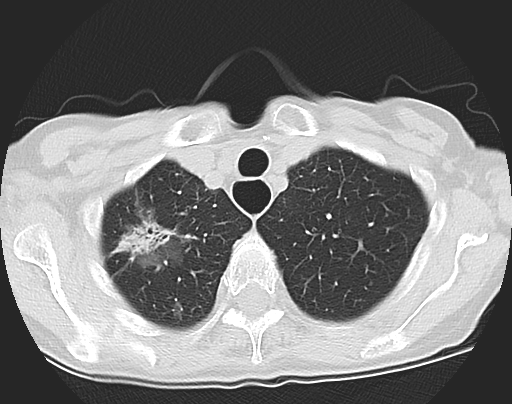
Thoracic CT, axial slice, lung window.
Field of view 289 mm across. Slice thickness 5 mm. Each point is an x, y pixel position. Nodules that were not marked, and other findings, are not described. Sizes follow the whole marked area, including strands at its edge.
On this image: This slice shows a mass of about 42 x 26 mm in the right upper lobe. Location on the image: (141, 240).